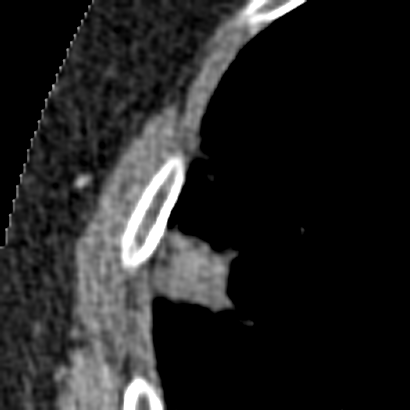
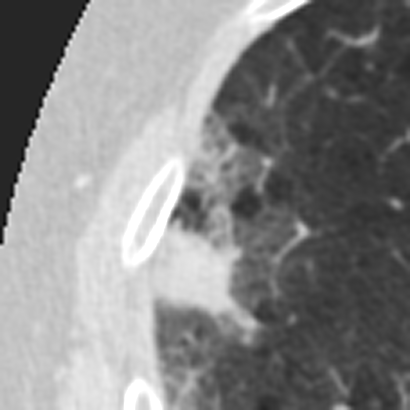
Thoracic CT, targeted transverse slice, shown in a soft-tissue window and a lung window.
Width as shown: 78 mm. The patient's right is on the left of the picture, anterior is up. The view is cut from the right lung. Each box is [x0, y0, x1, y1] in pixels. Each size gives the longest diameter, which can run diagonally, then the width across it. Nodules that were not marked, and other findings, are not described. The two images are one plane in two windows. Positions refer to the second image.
There is a solid nodule in the right lung, in contact with the chest wall pleura, measuring about 18 x 17 mm. It is dense throughout, with no ground-glass part. On the soft-tissue window it remains visible, about 40 HU. Its bounding box is [151, 237, 235, 308].